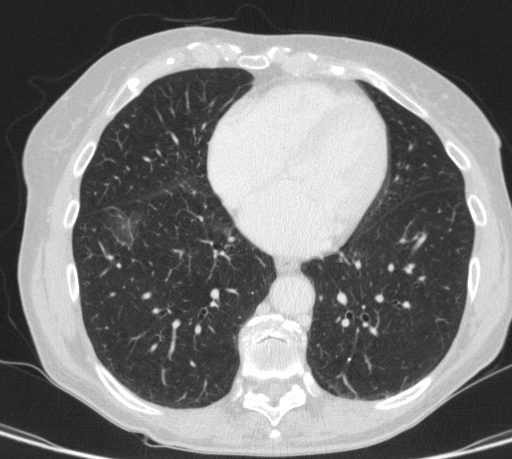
CT of the chest with intravenous contrast, axial image, lung window settings.
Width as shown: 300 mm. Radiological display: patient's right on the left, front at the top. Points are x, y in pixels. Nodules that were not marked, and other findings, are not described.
Description: A nodule is seen in the lower zone of the right lung, anteriorly; it measures about 4 mm on this slice. Location on the image: (127, 126).